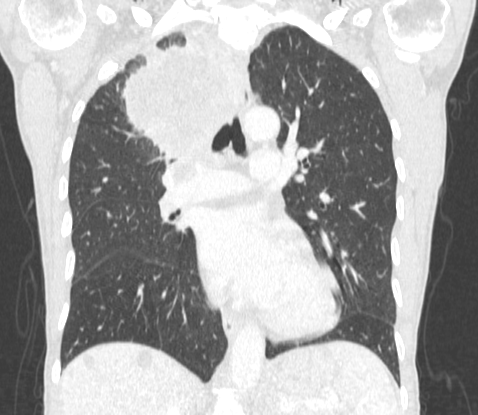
Thoracic CT, coronal reformatted image, lung window.
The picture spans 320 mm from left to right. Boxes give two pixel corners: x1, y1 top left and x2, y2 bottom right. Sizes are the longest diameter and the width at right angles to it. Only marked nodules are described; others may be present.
On this image: Solid lung mass in the right upper lobe, about 84 by 79 mm. It is dense throughout, with no ground-glass part. It lies within x1=124 y1=42 x2=242 y2=156.
Summary: Right upper lobe: solid lung mass, 84 mm. A lung mass over 3 cm is treated as cancer until proven otherwise and usually needs PET/CT and tissue sampling.